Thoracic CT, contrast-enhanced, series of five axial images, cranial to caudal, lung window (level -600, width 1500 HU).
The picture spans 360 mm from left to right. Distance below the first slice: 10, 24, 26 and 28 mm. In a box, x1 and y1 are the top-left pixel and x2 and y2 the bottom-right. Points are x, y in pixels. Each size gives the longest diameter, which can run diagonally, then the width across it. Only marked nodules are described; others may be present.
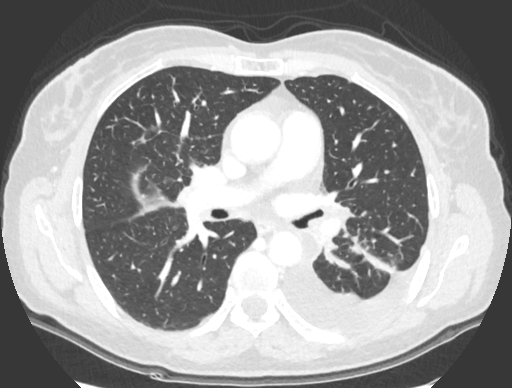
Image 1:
There is an irregular nodule or cluster of touching nodules in the left lung, posteriorly, surrounded by aerated lung, measuring about 13 x 8 mm. Location on the image: x1=351 y1=236 x2=361 y2=252.
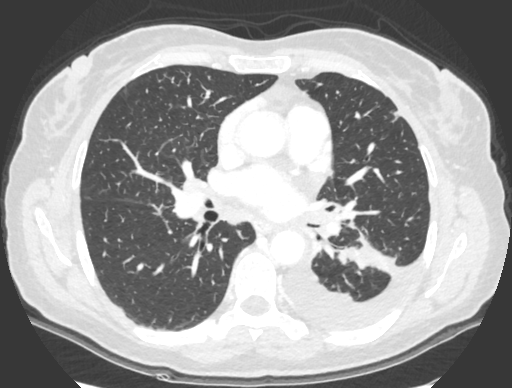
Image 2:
This slice shows a solid nodule of about 6 x 4 mm in the left lung, anterior. It is larger on the slices below. It lies within x1=394 y1=110 x2=401 y2=116.
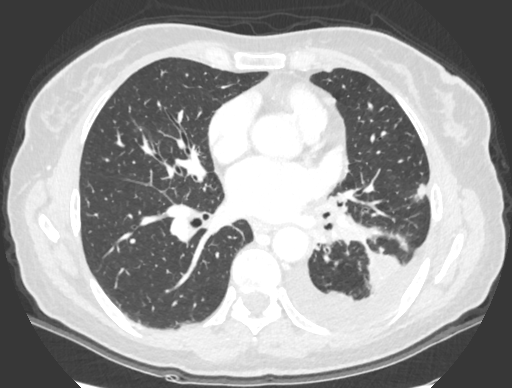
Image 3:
There is a solid nodule in the left lung, measuring about 9 x 6 mm. Position: x1=418 y1=186 x2=425 y2=198.
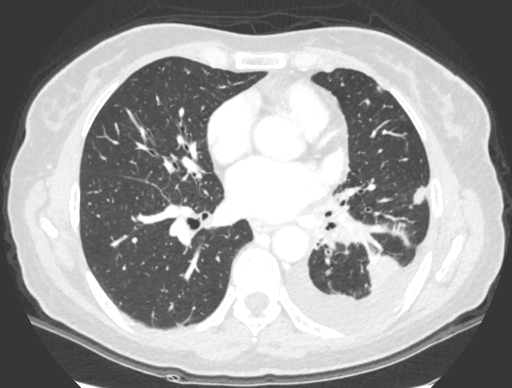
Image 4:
Two nodules are seen on this slice. (1) Nodule, 4 mm, in the left lung, anteriorly, at (380, 90). (2) Solid nodule, 16 x 9 mm, in the left lung, abutting the pleura, within x1=413 y1=185 x2=426 y2=206.
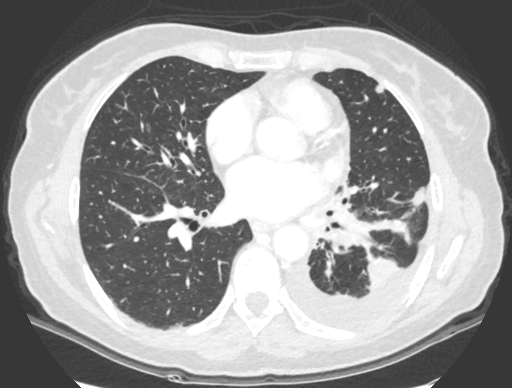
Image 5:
There are two pulmonary nodules on this slice. (1) Nodule, 6 mm, in the left lung, anteriorly, in contact with the chest wall pleura, within x1=377 y1=85 x2=384 y2=92. (2) Solid nodule, 14 x 8 mm, in the left lung, within x1=412 y1=189 x2=424 y2=206.
Impression: Multiple pulmonary nodules in the left lung.